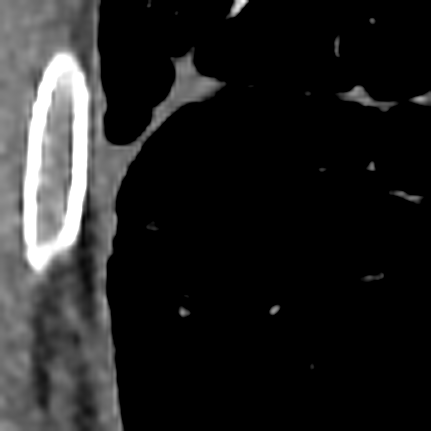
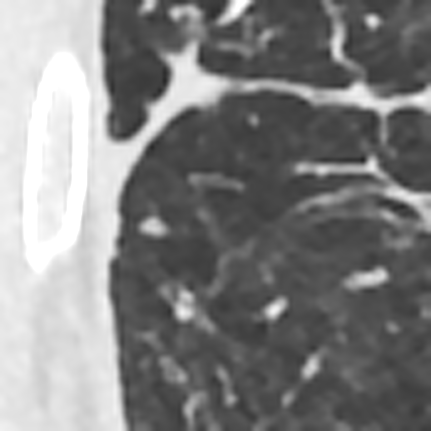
Thoracic CT, enlarged axial slice, shown in a soft-tissue window and a lung window.
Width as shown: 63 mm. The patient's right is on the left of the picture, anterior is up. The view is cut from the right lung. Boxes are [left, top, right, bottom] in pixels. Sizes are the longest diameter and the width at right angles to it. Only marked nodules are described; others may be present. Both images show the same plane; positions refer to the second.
Nodule in the right lung, subpleural, about 4 mm. Location on the image: [144, 218, 167, 237].